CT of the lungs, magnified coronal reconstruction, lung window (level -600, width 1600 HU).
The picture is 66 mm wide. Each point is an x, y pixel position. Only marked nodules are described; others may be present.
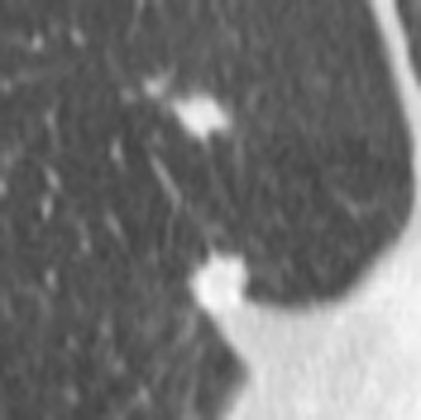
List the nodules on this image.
This plane shows two pulmonary nodules. (1) 10 by 7 mm nodule, at (200, 114). (2) 11 by 10 mm solid nodule, at (222, 286).